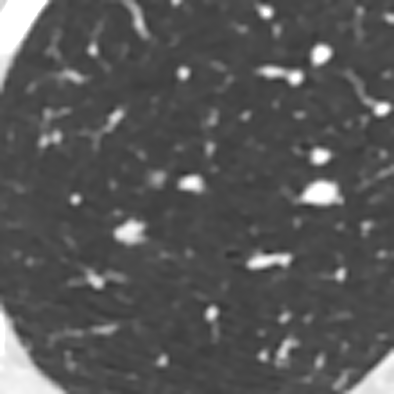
Chest CT, transverse slice, magnified, lung window settings.
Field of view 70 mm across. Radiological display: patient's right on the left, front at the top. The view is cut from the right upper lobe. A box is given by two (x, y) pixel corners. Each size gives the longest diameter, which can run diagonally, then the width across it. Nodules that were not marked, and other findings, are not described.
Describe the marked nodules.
There are two pulmonary nodules on this slice. (1) 5 mm pulmonary nodule in the right upper lobe, within (115, 222)-(142, 246). (2) 3 mm pulmonary nodule in the right lung, within (150, 172)-(166, 185).